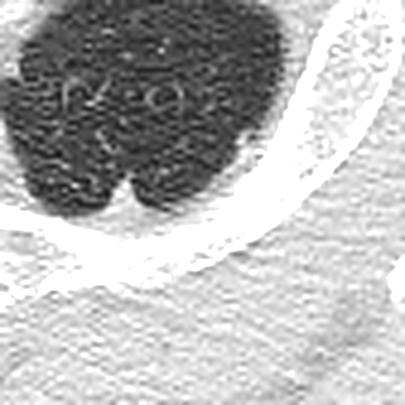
Chest CT, enlarged transverse slice, lung window (level -500, width 1500 HU).
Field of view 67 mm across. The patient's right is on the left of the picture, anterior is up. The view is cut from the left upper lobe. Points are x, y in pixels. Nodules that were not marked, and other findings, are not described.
On this image: There is a solid lesion in the left upper lobe, against the costal pleura, measuring about 10 by 7 mm. It is dense throughout, with no ground-glass part. It lies at (127, 205).